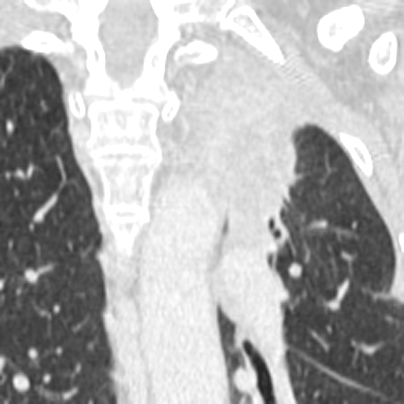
CT of the chest, coronal reformat, magnified, lung window.
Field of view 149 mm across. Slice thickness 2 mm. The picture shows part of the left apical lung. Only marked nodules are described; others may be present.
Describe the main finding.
This plane shows a solid mass of about 6.4 x 5.2 cm in the left apical zone.
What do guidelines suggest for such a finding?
A lung mass over 3 cm is treated as cancer until proven otherwise and usually needs PET/CT and tissue sampling.